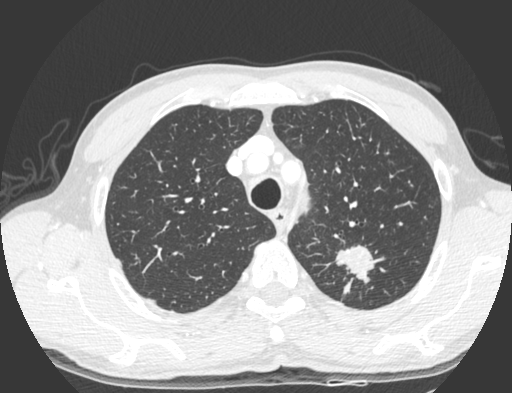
Thoracic CT, series of four axial images, cranial to caudal, lung window.
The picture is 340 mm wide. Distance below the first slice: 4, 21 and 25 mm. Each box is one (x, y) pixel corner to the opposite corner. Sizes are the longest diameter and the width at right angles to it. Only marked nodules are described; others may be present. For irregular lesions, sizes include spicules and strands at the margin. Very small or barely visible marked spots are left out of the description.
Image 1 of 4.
There are two pulmonary nodules on this slice. (1) 7 x 3 mm solid nodule in the left upper zone, posteriorly, peripheral, within (344, 283) to (350, 292). (2) 30 x 24 mm solid nodule in the left upper zone, posteriorly, surrounded by aerated lung, within (337, 246) to (381, 281).
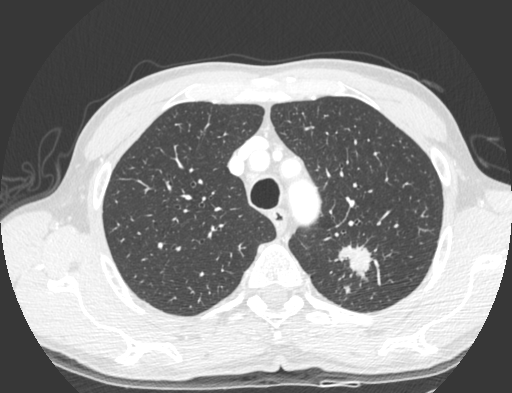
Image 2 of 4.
There is a solid nodule in the left upper zone, posteriorly, measuring about 22 x 18 mm. Its bounding box is (340, 246) to (370, 275).
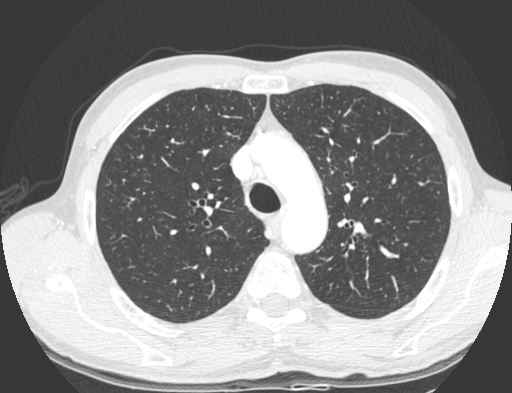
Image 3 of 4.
No nodule is recorded at this level.
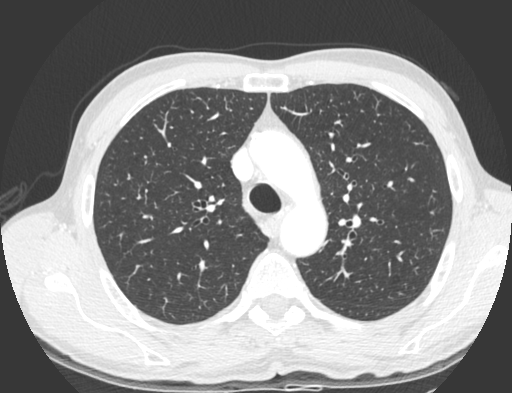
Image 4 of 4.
No nodule is marked on this slice.
IMPRESSION: These slices show two nodules in the left lung.